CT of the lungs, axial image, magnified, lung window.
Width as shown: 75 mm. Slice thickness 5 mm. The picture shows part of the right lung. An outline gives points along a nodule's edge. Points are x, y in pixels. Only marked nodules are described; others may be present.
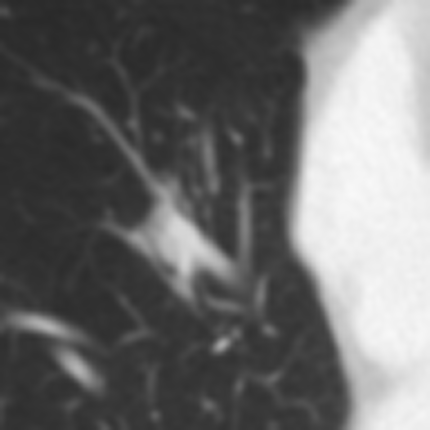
This slice shows a solid lung nodule of about 16 x 11 mm in the right lung, away from the chest wall. Its outline runs through (163, 193) (139, 239) (171, 276) (189, 281) (201, 263) (200, 230) (180, 210) (178, 199).